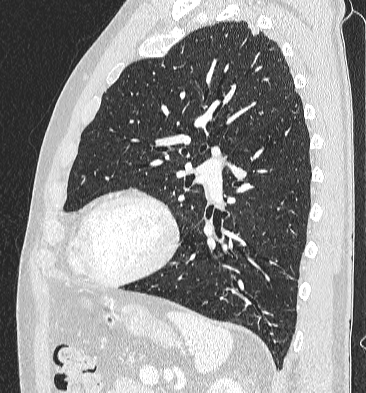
CT of the chest with intravenous contrast, sagittal reformat, lung window (level -500, width 1500 HU).
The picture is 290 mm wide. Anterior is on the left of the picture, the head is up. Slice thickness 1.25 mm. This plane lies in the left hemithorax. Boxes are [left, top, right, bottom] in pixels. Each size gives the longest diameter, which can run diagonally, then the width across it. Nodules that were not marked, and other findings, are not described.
Solid lesion in the left upper lobe, posterior, about 7 mm. It lies within [251, 27, 258, 34].